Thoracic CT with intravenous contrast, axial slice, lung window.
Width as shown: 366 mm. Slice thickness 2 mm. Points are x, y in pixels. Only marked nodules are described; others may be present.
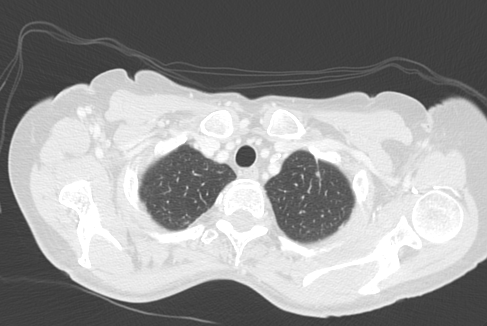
Findings: There is a nodule in the upper zone of the left lung, anteriorly, close to the pleura, measuring about 0.6 x 0.4 cm. Distance to the pleura is about 8 mm. Position: (318, 174).
Impression: Nodule in the left upper zone, 0.6 cm.